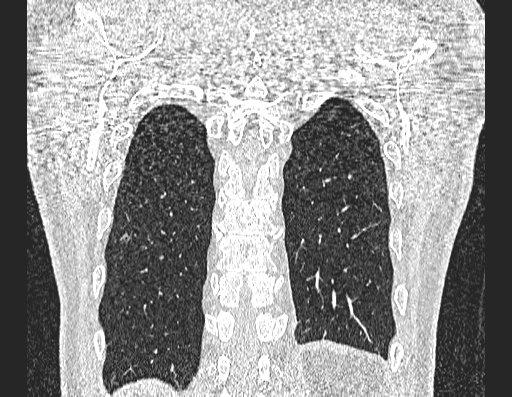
Chest CT, coronal reformat, lung window.
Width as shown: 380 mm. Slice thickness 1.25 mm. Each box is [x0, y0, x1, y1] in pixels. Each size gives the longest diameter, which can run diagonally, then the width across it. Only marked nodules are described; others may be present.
- Findings: A nodule is seen in the right lung; it measures about 0.6 x 0.5 cm on this plane.
- Position: [122, 234, 129, 240].